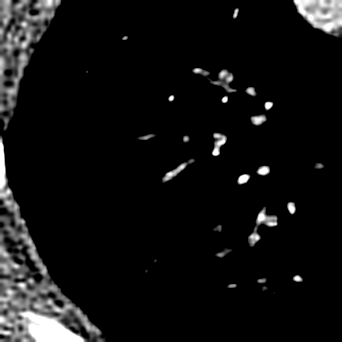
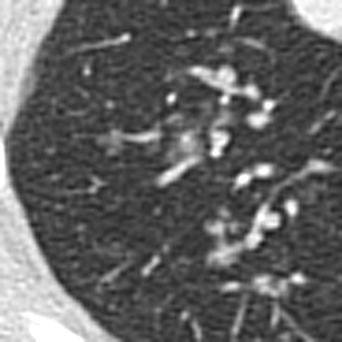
Thoracic CT, enlarged axial image, mediastinal window, then lung window.
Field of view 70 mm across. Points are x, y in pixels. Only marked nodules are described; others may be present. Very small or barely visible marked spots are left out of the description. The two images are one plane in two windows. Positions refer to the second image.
FINDINGS: This slice shows at least two nodules. (1) Irregular nodule or cluster of touching nodules, 12 x 9 mm, away from the chest wall, at (225, 255). (2) 8 x 5 mm nodule, at (262, 284).
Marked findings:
Multiple pulmonary nodules, up to 12 mm here.